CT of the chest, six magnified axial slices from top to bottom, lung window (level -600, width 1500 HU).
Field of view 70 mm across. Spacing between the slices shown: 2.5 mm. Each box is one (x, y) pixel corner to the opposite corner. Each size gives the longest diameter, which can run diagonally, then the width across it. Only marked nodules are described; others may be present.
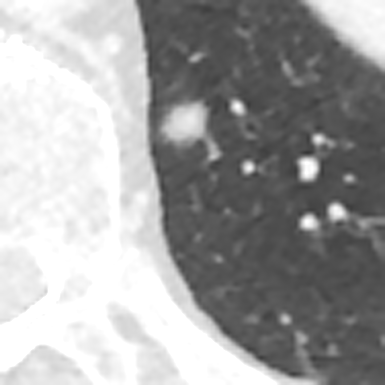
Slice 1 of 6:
Solid nodule in the lung, about 10 x 8 mm. This slice passes near its upper edge. Position: (160, 102) to (212, 146).
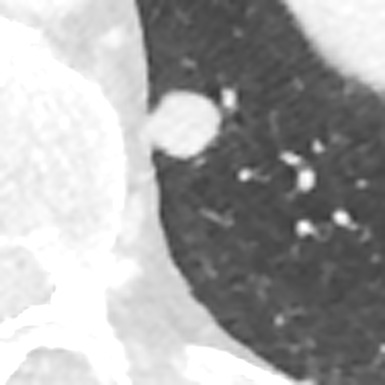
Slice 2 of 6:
This slice shows a solid nodule of about 14 x 12 mm in the lung. Its bounding box is (147, 94) to (224, 163).
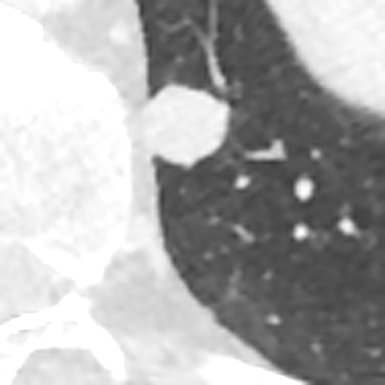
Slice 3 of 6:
A rounded solid nodule is seen in the lung; it measures about 16 x 15 mm on this slice. It is of uniform soft-tissue density and hides the vessels within it. Position: (144, 90) to (228, 170).
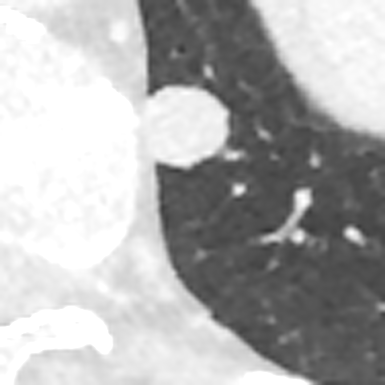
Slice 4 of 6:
This slice shows a round solid nodule of about 17 x 16 mm in the lung. Its bounding box is (145, 90) to (228, 167).
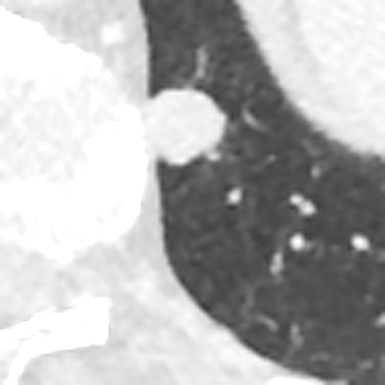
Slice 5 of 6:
Round solid nodule in the lung, about 16 x 14 mm. It lies within (144, 90) to (228, 167).
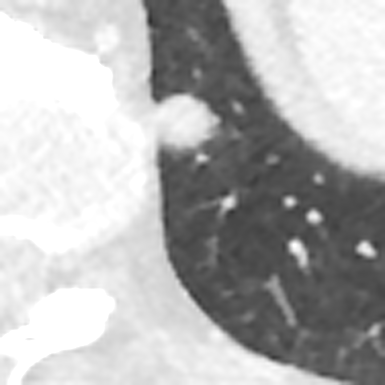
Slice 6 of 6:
There is a solid nodule in the lung, measuring about 12 x 10 mm. Location on the image: (156, 98) to (220, 151).
IMPRESSION: Solid nodule in the lung. It measures 17 x 16 mm on its widest slice and 15 mm from top to bottom, volume about 2 mL.